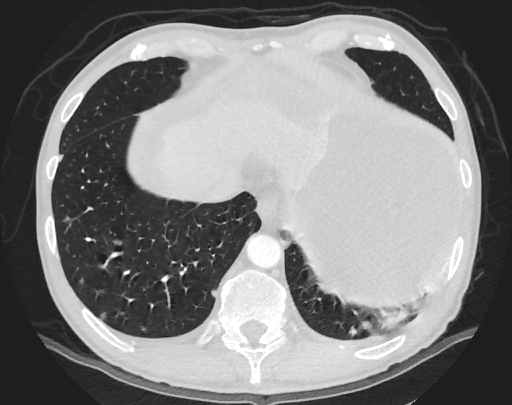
CT of the lungs, axial slice, lung window (level -450, width 1500 HU).
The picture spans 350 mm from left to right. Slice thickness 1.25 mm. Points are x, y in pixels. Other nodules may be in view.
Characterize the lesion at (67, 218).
Nodule in the lower zone of the right lung, about 0.3 x 0.3 cm.
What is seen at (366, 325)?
Nodule in the left basal zone, posteriorly, about 0.7 x 0.6 cm.
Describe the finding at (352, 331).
Nodule in the left basal lung, posterior, about 0.8 x 0.6 cm.